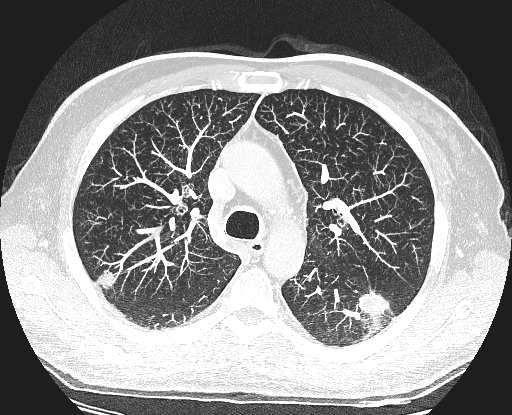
Thoracic CT, 10 mm axial MIP, lung window.
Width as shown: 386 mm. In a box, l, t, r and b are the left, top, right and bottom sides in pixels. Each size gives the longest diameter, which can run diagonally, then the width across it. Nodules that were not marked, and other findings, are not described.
FINDINGS: This projection shows two pulmonary lesions. (1) Nodule, 1.8 x 1.6 cm, in the upper zone of the right lung, posteriorly, within l=95, t=268, r=116, b=291. (2) Lung mass, 3.7 x 2.6 cm, in the left lung, posterior, within l=359, t=291, r=389, b=339.
IMPRESSION: Multiple pulmonary lesions in both lungs, up to 3.7 cm here.